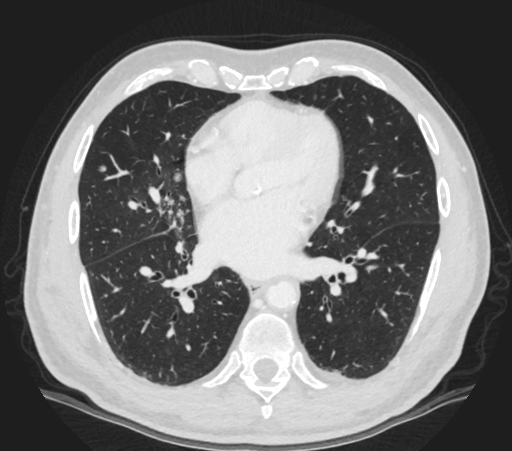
Chest CT, contrast-enhanced, seven axial slices from top to bottom, lung window (level -450, width 1500 HU).
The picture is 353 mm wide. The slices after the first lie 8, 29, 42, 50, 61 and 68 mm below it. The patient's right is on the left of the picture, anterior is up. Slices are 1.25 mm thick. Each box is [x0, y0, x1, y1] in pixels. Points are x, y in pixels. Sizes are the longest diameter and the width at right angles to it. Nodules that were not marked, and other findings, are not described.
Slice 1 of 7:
There are two pulmonary nodules on this slice. (1) 0.5 x 0.4 cm nodule in the right lower lung, anteriorly, within [100, 165, 106, 171]. (2) Nodule, 0.6 x 0.6 cm, in the right lower lung, within [174, 173, 180, 181].
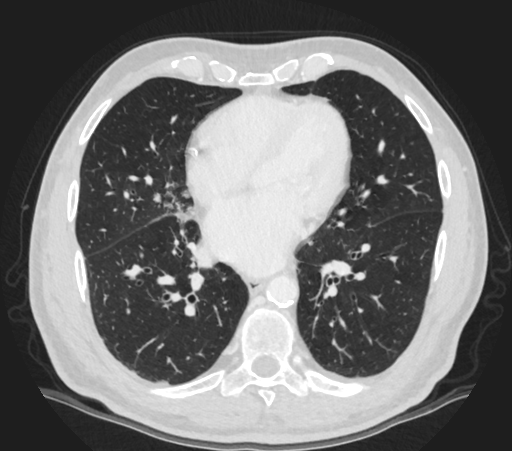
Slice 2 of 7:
There is a nodule in the right lower zone, surrounded by aerated lung, measuring about 0.7 x 0.6 cm. It lies within [153, 194, 160, 203].
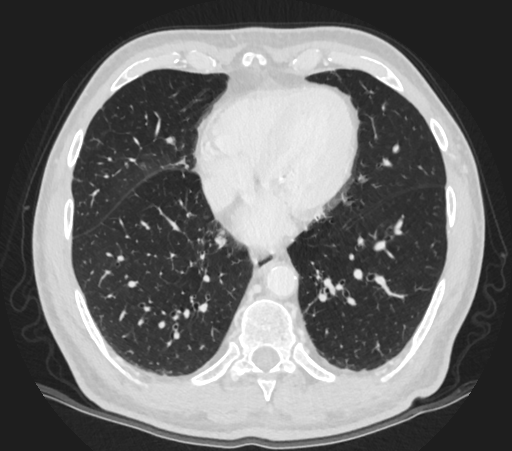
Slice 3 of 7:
This slice shows two pulmonary nodules. (1) 0.5 x 0.4 cm nodule in the lower zone of the right lung, anterior, surrounded by aerated lung, within [167, 137, 173, 142]. (2) Nodule, 0.5 x 0.4 cm, in the right lower zone, within [217, 237, 223, 243].
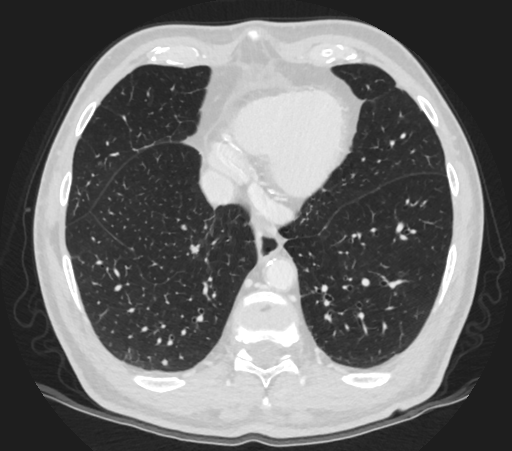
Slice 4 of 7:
This slice shows three pulmonary nodules. (1) 0.5 x 0.4 cm nodule in the lower zone of the right lung, posteriorly, peripheral, at (165, 363). (2) Nodule, 0.4 x 0.3 cm, in the right lower lung, at (184, 226). (3) Nodule, 0.7 x 0.4 cm, in the right lower zone, away from the chest wall, within [191, 245, 197, 255].
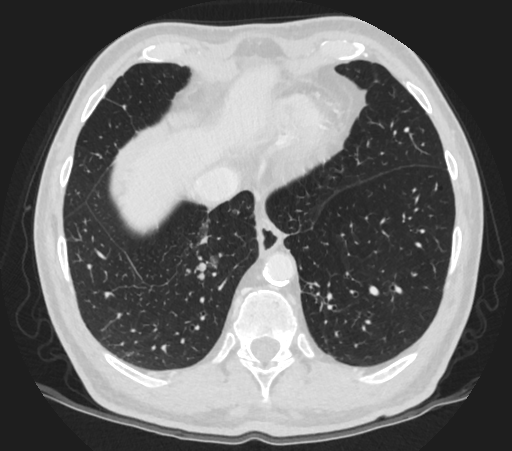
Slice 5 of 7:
This slice shows a cluster of touching nodules or irregular nodule of about 1.1 x 0.6 cm in the right lower zone, away from the chest wall. Location on the image: [198, 264, 204, 279].
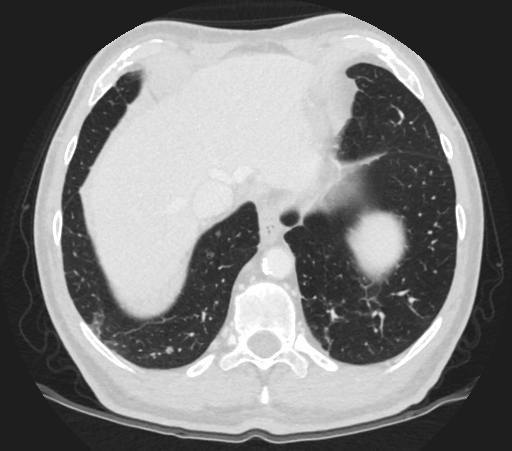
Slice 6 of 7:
Nodule in the right lower lung, posterior, about 0.4 x 0.4 cm. Position: (170, 349).
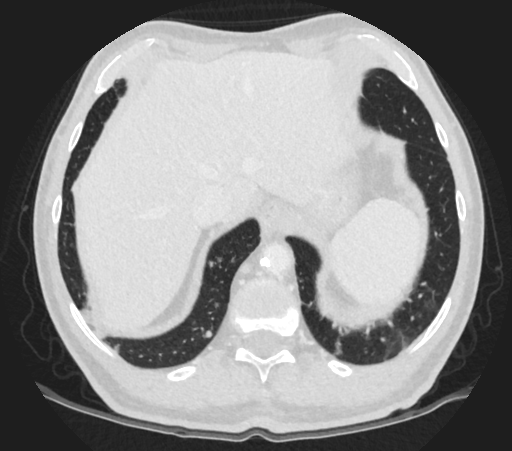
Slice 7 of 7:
There are two pulmonary nodules on this slice. (1) Nodule, 0.5 x 0.5 cm, in the right lower lung, posterior, within [205, 331, 212, 337]. (2) 0.3 x 0.3 cm nodule in the lower zone of the right lung, at (211, 263).
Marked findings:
Multiple pulmonary nodules in the right lung.